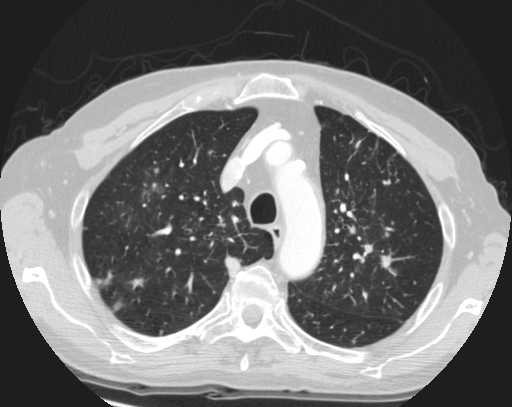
Thoracic CT, axial image, lung window settings.
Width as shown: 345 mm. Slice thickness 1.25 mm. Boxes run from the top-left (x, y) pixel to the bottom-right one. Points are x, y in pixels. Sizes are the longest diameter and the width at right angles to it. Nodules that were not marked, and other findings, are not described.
Description: This slice shows five pulmonary nodules. (1) Nodule, 9 x 7 mm, in the right upper zone, posteriorly, away from the chest wall, within (132, 278) to (143, 287). (2) Nodule, 4 mm, in the upper zone of the right lung, anteriorly, at (156, 171). (3) 4 mm nodule in the right upper zone, at (235, 203). (4) Nodule, 4 mm, in the left upper zone, posteriorly, in contact with the chest wall pleura, at (354, 342). (5) Nodule, 9 mm, in the left upper lung, surrounded by aerated lung, within (381, 256) to (391, 267).
Impression: Five pulmonary nodules in both lungs, the largest 9 mm on this slice.